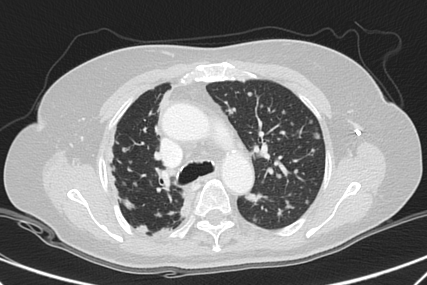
Chest CT, transverse slice, lung window.
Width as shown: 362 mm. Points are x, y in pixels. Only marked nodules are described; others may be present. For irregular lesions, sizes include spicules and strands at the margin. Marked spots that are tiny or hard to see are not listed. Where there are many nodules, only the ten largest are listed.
- Findings: This slice shows many nodules. (1) 0.5 x 0.4 cm irregular nodule or cluster of touching nodules, anterior, at (230, 110). (2) Nodule, 0.4 x 0.4 cm, in the left lung, anteriorly, at (250, 94). (3) Cluster of touching nodules or irregular nodule, 2.0 x 1.1 cm, in the left upper zone, posterior, at (252, 197). (4) Nodule, 0.5 x 0.3 cm, in the left lung, away from the chest wall, at (278, 176). (5) Nodule, 0.4 x 0.3 cm, in the upper zone of the left lung, posterior, at (279, 213). (6) 0.4 x 0.3 cm nodule in the left upper lung, anteriorly, at (284, 112). (7) 0.4 x 0.4 cm nodule in the left lung, posterior, at (287, 202). (8) 0.4 x 0.3 cm nodule in the left lung, surrounded by aerated lung, at (296, 171). (9) 0.4 x 0.3 cm nodule in the left upper lung, posterior, at (307, 202). (10) 0.6 x 0.5 cm nodule in the left mid lung, at (317, 136).